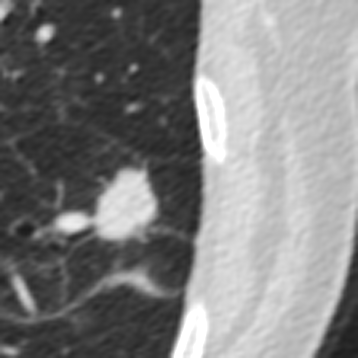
CT of the lungs, targeted axial slice, lung window.
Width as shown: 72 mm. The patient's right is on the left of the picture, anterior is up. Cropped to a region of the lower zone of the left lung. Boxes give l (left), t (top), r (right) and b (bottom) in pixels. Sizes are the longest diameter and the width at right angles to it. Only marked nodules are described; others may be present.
FINDINGS: There is a solid pulmonary nodule in the lower zone of the left lung, measuring about 1.4 x 1.0 cm. Its bounding box is l=99, t=173, r=156, b=239.